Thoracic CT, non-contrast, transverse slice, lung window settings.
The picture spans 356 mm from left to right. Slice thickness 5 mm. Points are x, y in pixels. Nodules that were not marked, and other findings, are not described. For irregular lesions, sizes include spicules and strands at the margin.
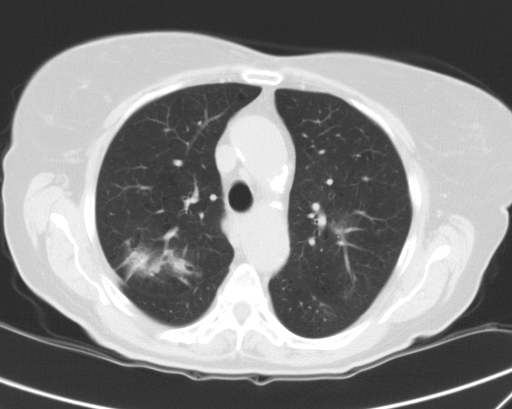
Findings: A group of merging nodules or irregular mass is seen in the upper zone of the right lung, posterior; it measures about 5.3 x 3.2 cm on this slice. It lies at (138, 263).